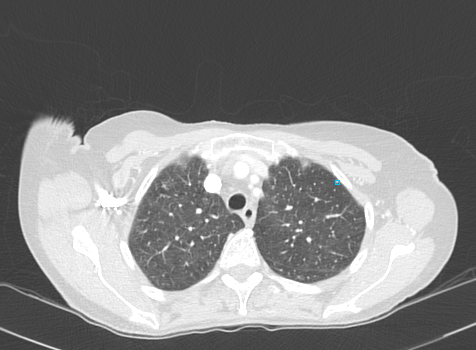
CT of the chest, axial slice, lung window (level -600, width 1600 HU).
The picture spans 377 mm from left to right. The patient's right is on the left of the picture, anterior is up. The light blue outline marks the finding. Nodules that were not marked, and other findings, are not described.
Description: Nodule in the left upper zone, anteriorly, abutting the pleura, about 3 mm.
Summary: Left upper zone: nodule, 3 mm.